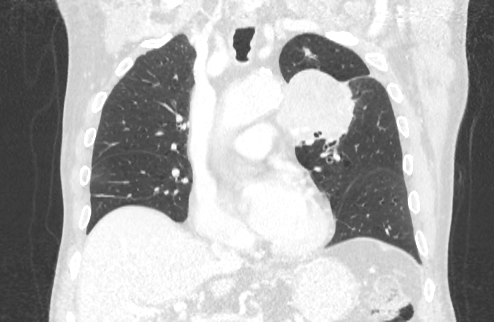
Chest CT, contrast-enhanced, coronal reformat, lung window settings.
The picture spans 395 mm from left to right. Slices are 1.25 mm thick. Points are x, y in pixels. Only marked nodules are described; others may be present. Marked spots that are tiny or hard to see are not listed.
- Findings: There is a solid nodule in the left upper lobe, measuring about 0.5 x 0.4 cm.
- Appearance: It is dense throughout, with no ground-glass part.
- Position: (308, 53).